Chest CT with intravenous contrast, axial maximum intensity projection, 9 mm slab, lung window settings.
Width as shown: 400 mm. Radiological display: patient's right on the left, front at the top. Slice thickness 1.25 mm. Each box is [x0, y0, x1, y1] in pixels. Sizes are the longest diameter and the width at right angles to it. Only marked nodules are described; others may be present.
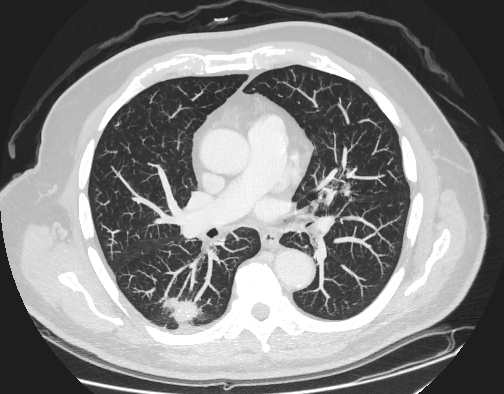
Description: An irregularly shaped solid nodule is seen in the mid zone of the right lung, posteriorly; it measures about 29 x 22 mm on this projection. It lies within [163, 298, 198, 324].
Conclusion: Mid zone of the right lung: solid nodule, 29 mm.